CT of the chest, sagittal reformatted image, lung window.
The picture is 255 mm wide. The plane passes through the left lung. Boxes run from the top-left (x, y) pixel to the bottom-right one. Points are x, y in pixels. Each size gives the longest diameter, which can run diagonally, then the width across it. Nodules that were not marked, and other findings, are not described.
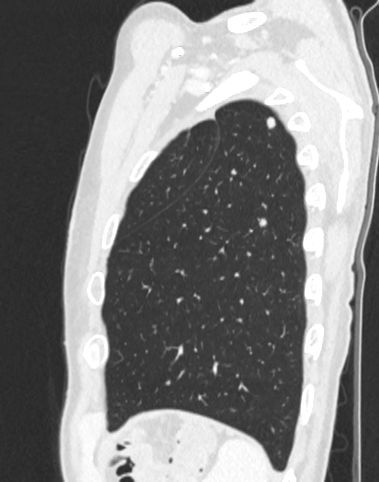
Two nodules are seen on this plane. (1) Solid nodule, 4 mm, in the left mid zone, at (262, 221). (2) 5 mm solid nodule in the left upper zone, posteriorly, within (268, 119) to (274, 126).